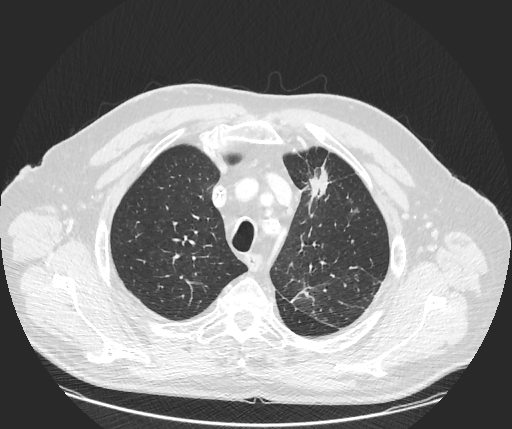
CT of the chest, whole-chest slice followed by magnified views.
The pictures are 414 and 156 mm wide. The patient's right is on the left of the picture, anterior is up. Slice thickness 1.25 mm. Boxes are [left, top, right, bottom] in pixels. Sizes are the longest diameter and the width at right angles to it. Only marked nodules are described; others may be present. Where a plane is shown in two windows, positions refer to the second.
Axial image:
A solid nodule is seen in the upper zone of the left lung, anteriorly; it measures about 28 by 16 mm on this slice. Position: [309, 167, 327, 199].
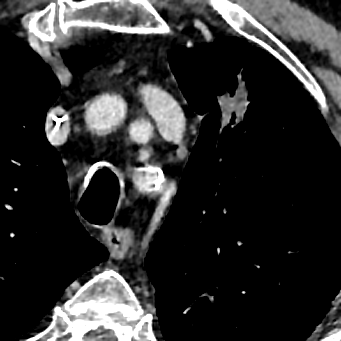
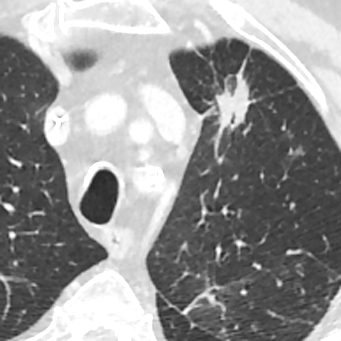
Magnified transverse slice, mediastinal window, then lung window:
This slice shows a solid nodule of about 28 by 16 mm in the left upper zone. Position: [216, 74, 248, 131].
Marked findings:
Solid nodule in the left upper lung, up to 28 mm on these images.